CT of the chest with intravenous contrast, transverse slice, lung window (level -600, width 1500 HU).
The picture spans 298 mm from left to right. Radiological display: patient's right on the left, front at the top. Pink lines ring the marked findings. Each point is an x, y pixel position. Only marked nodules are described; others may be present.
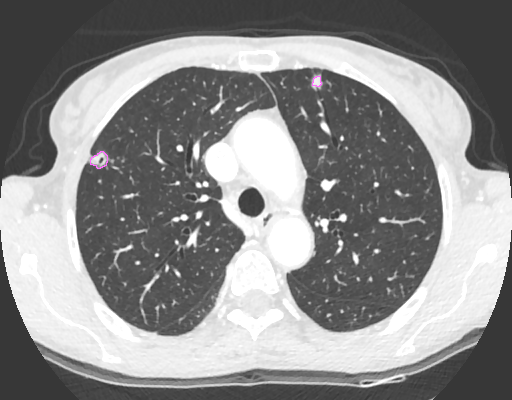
Findings: This slice shows two pulmonary nodules. (1) 1.0 x 0.8 cm nodule in the upper zone of the right lung, at (100, 160). (2) Nodule, 0.5 x 0.4 cm, in the left upper lung, anteriorly, at (317, 80).
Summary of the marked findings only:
Multiple pulmonary nodules in both lungs, up to 1.0 cm here.